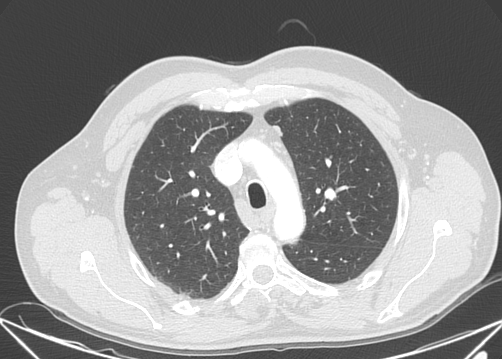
Chest CT with intravenous contrast, six axial slices from top to bottom, lung window settings.
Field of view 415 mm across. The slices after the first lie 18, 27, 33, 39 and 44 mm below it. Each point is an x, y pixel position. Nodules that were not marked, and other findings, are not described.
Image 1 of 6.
Nodule in the upper zone of the left lung, anteriorly, abutting the mediastinal or hilar structures, about 1.2 x 0.6 cm. Location on the image: (277, 129).
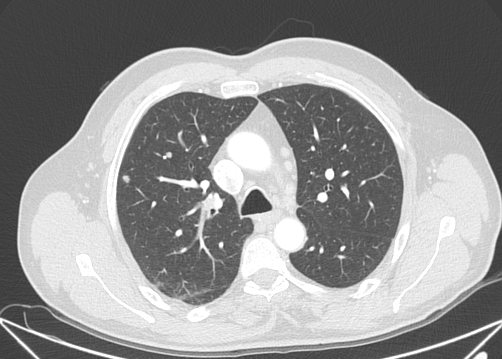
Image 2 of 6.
There are two pulmonary nodules on this slice. (1) Nodule, 0.8 x 0.6 cm, in the upper zone of the right lung, subpleural, at (127, 179). (2) Nodule, 0.4 x 0.4 cm, in the right upper lung, at (169, 155).
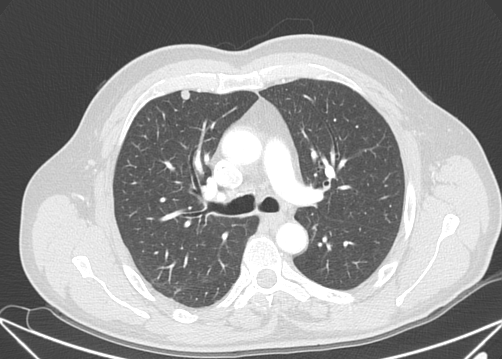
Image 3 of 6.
There is a rounded nodule in the right lung, anterior, against the costal pleura, measuring about 0.9 x 0.8 cm. Position: (185, 95).
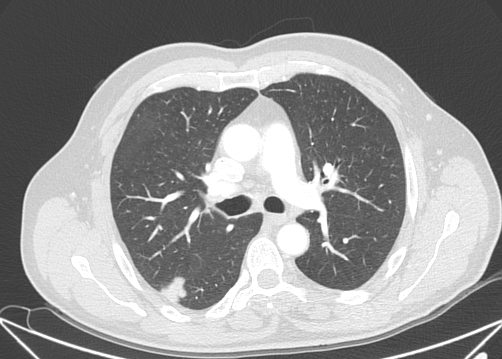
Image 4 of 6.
There is a solid nodule in the right mid lung, posteriorly, measuring about 2.3 x 1.8 cm. Position: (175, 291).
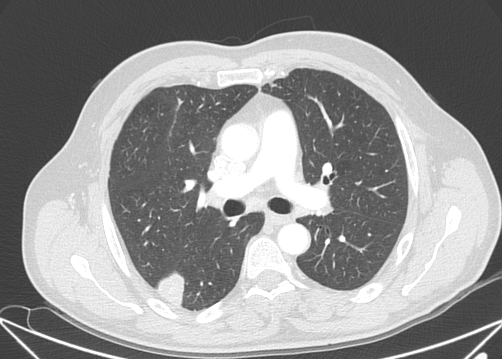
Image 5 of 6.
This slice shows a solid nodule of about 2.8 x 2.4 cm in the mid zone of the right lung, posteriorly, in contact with the chest wall pleura. It lies at (173, 287).
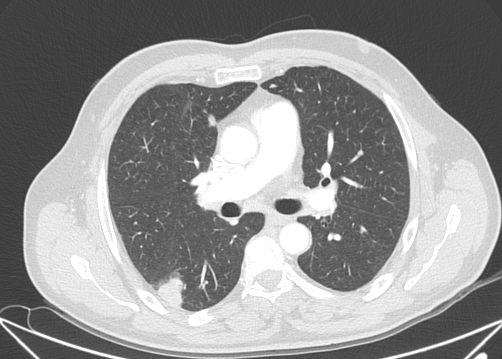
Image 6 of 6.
Two nodules are seen on this slice. (1) 2.6 x 2.2 cm solid nodule in the mid zone of the right lung, posterior, abutting the pleura, at (172, 292). (2) 1.1 x 0.8 cm nodule in the right mid zone, anterior, against the mediastinum or hilum, at (212, 120).
Impression: Multiple pulmonary nodules in both lungs.